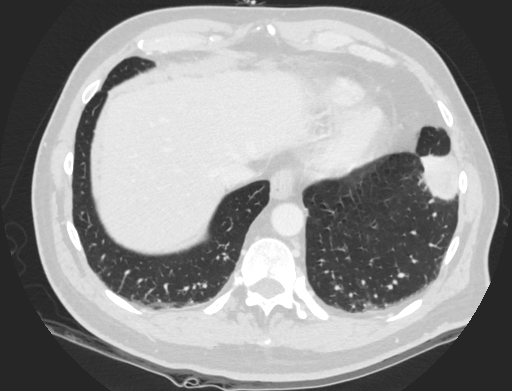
CT of the chest with intravenous contrast, axial slice, lung window.
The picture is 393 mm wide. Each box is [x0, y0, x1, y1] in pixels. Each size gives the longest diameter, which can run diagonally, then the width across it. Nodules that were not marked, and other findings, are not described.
- Findings: This slice shows a solid mass of about 34 x 28 mm in the left basal lung, anteriorly.
- Appearance: It is dense throughout, with no ground-glass part.
- Position: It lies within [425, 155, 459, 198].